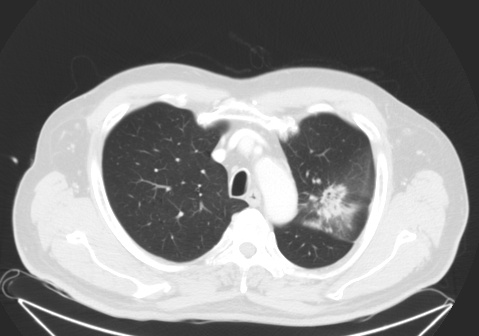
Chest CT with intravenous contrast, an overview slice, then enlarged views.
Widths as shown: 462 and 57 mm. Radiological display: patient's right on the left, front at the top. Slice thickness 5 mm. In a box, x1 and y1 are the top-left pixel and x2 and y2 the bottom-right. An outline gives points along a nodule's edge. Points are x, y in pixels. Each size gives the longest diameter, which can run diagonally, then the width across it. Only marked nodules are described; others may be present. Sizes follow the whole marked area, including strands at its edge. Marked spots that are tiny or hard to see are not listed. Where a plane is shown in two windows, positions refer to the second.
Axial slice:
Two lesions are seen on this slice. (1) 58 by 46 mm solid mass in the left upper lobe, surrounded by aerated lung, outline 360,205 342,204 348,190 340,183 331,185 314,205 318,218 303,223 331,233 322,222 339,217 351,228 351,216. (2) Nodule, 10 by 6 mm, in the left upper lung, posterior, surrounded by aerated lung, within x1=336 y1=220 x2=342 y2=230.
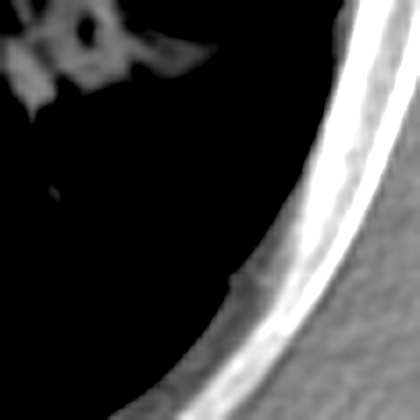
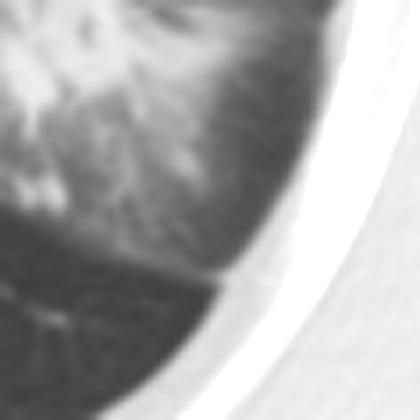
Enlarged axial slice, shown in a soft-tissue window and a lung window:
This slice shows a nodule of about 10 by 6 mm in the lung, surrounded by aerated lung. Its bounding box is x1=93 y1=124 x2=141 y2=198.
IMPRESSION: Two lesions are seen on these slices in the left lung.